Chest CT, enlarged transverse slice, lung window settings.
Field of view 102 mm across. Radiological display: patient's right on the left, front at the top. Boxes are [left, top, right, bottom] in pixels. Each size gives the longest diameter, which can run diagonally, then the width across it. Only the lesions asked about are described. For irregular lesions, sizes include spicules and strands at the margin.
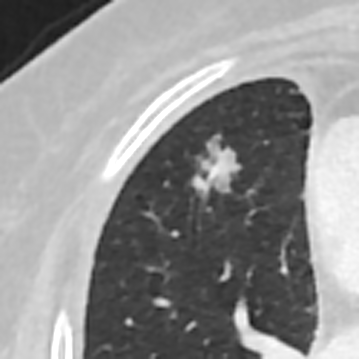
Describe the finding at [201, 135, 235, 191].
Solid nodule, about 16 by 10 mm.